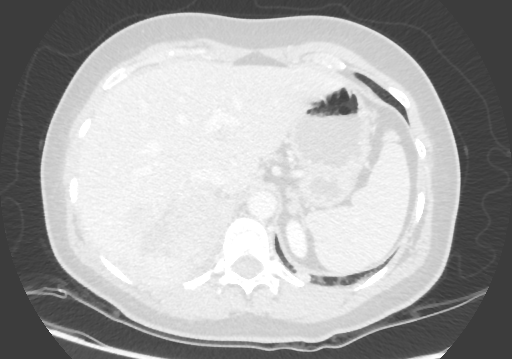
CT of the lungs with intravenous contrast, axial image, lung window (level -600, width 1600 HU).
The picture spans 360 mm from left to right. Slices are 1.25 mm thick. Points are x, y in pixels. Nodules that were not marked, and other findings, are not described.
- Findings: This slice shows a nodule of about 14 x 7 mm in the left lung.
- Position: (300, 274).